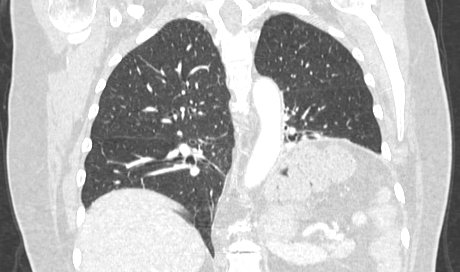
CT of the chest with intravenous contrast, coronal reformatted image, lung window.
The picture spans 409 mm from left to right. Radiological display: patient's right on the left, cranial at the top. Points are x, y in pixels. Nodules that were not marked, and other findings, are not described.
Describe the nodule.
A lung nodule is seen in the right lung; it measures about 4 mm on this plane.
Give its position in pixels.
Location on the image: (213, 154).